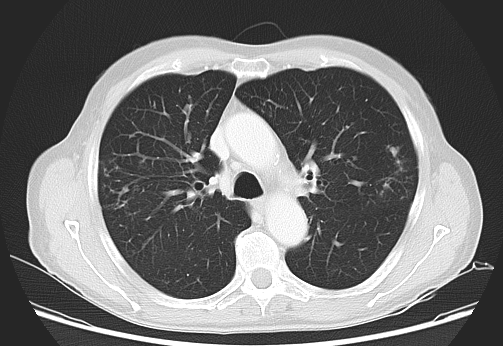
CT of the chest with intravenous contrast, transverse slice, lung window settings.
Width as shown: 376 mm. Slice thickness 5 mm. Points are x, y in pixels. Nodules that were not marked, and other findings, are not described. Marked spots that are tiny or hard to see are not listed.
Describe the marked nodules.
At least six nodules are seen on this slice. (1) Nodule, 4 mm, in the right upper zone, subpleural, at (106, 175). (2) Nodule, 9 x 5 mm, in the right upper lung, away from the chest wall, at (125, 190). (3) 6 x 4 mm nodule in the right upper zone, anterior, at (186, 109). (4) Nodule, 9 x 7 mm, in the upper zone of the left lung, at (395, 150). (5) 4 mm nodule in the upper zone of the left lung, at (399, 161). (6) Nodule, 5 x 2 mm, in the left upper zone, at (401, 167).